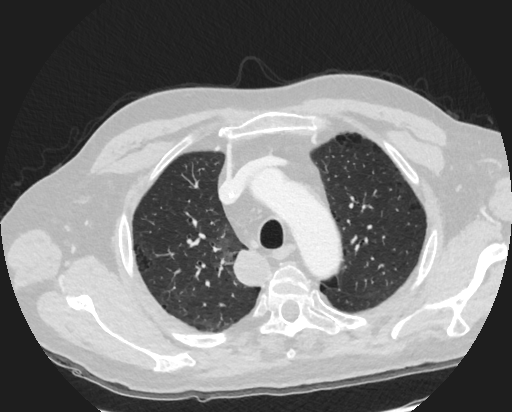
Thoracic CT with intravenous contrast, transverse slice, lung window settings.
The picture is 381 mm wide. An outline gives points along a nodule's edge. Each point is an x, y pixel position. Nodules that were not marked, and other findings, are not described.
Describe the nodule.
There is a solid mass in the right upper lung, against the mediastinum or hilum, measuring about 3.1 x 2.6 cm.
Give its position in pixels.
Its edge follows 242,250 239,253 235,264 235,273 238,279 244,284 250,286 263,285 267,282 270,277 270,268 268,262 257,251.